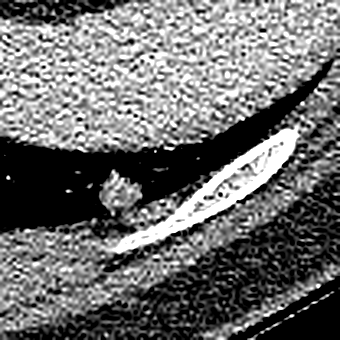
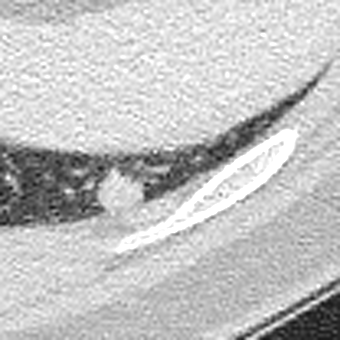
Thoracic CT, one nodule in several planes.
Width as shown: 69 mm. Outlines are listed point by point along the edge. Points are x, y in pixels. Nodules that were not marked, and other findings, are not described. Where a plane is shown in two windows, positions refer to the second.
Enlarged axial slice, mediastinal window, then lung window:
Solid nodule in the lung, abutting the pleura, about 10 x 10 mm. Its outline runs through (113, 167) (101, 183) (105, 210) (143, 204) (146, 184).
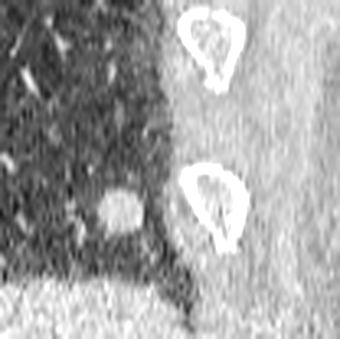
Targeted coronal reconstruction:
A solid nodule is seen in the lung; it measures about 11 x 10 mm on this plane. Outline: (106, 192) (100, 218) (113, 233) (128, 233) (133, 227) (146, 225) (147, 214) (137, 191).
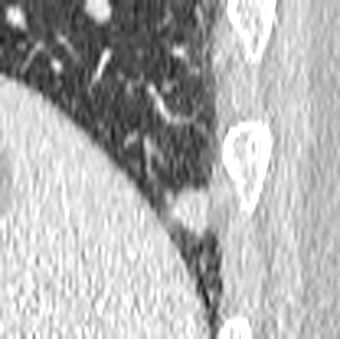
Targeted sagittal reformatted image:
This plane shows a solid nodule of about 10 x 9 mm in the lung. Its edge follows (183, 191) (170, 206) (170, 214) (192, 233) (206, 233) (211, 225) (212, 198) (206, 191).
Summary: Solid nodule in the lung. It measures 10 x 10 mm on its widest slice and 9 mm from top to bottom, volume about 430 mm³.